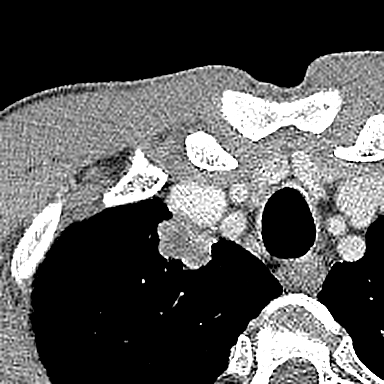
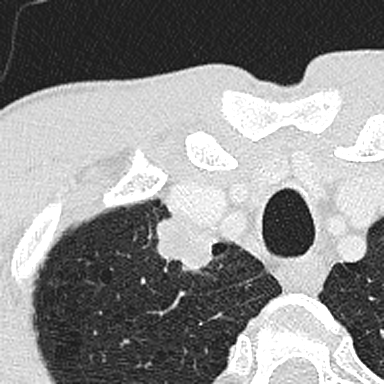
Chest CT, targeted axial slice, mediastinal window, then lung window.
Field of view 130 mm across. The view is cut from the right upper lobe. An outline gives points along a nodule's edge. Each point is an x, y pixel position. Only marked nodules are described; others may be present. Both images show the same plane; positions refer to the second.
- Findings: Solid lung nodule in the right upper lobe, against the mediastinum or hilum, about 22 by 18 mm.
- Appearance: It is dense throughout, with no ground-glass part. It is of soft-tissue attenuation, about 60 HU.
- Position: 157,226 159,250 166,259 181,262 190,269 210,264 213,249 220,242 220,236 213,228 202,227 185,214 170,216.
- Impression: Solid lung nodule in the right upper lobe, 22 mm.